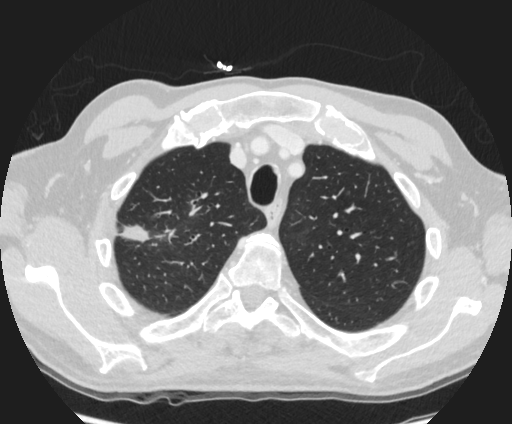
CT of the chest, series of six axial images, cranial to caudal, lung window.
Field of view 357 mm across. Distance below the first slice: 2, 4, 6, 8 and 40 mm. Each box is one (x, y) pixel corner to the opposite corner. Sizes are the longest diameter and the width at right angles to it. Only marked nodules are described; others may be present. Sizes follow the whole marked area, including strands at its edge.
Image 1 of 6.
A solid lesion is seen in the right upper zone; it measures about 23 x 11 mm on this slice. Location on the image: (116, 224) to (148, 240).
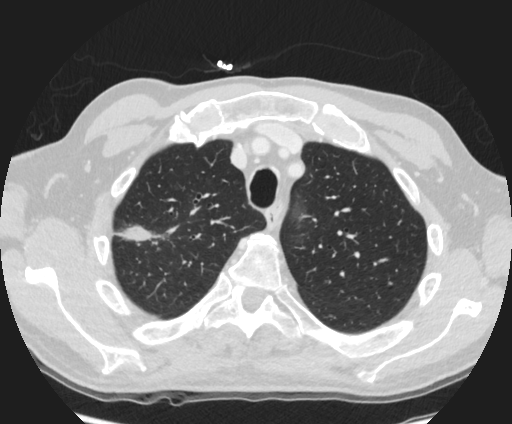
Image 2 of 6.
There is a solid lesion in the right upper zone, measuring about 26 x 10 mm. Position: (113, 226) to (150, 240).
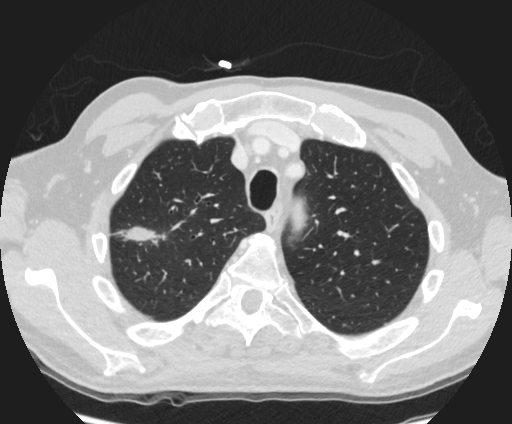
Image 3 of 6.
Elongated, band-like lesion in the right upper zone, about 32 x 9 mm. It lies within (113, 228) to (158, 240).
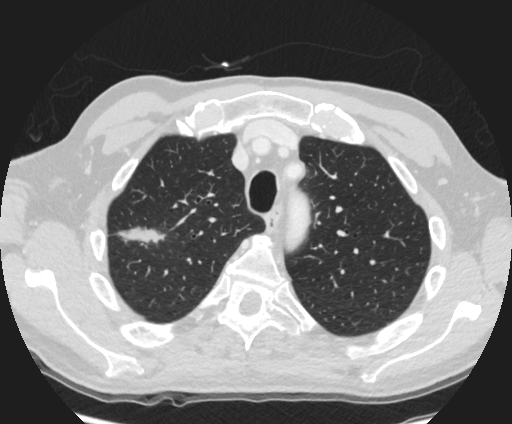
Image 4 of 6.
Elongated, band-like lesion in the upper zone of the right lung, abutting the pleura, about 33 x 10 mm. Its bounding box is (118, 228) to (164, 243).
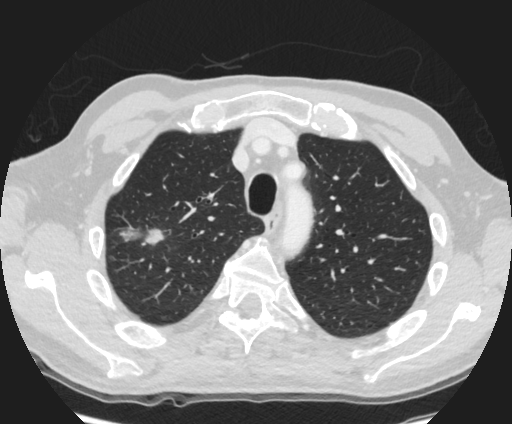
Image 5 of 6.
Two nodules are seen on this slice. (1) Solid lesion, 12 x 5 mm, in the upper zone of the right lung, within (120, 231) to (136, 237). (2) 12 x 11 mm solid lesion in the right upper zone, within (146, 229) to (162, 244).
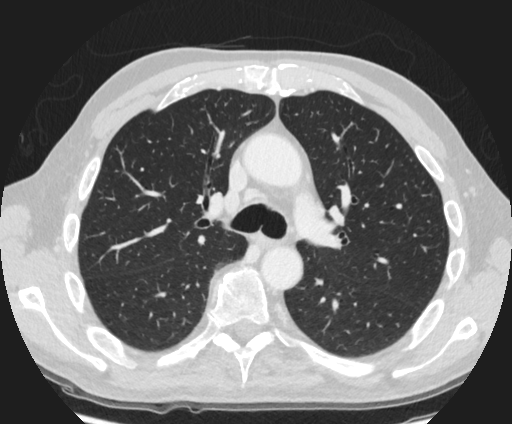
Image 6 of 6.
No nodule is recorded at this level.
Summary: These slices show multiple lesions in the right lung.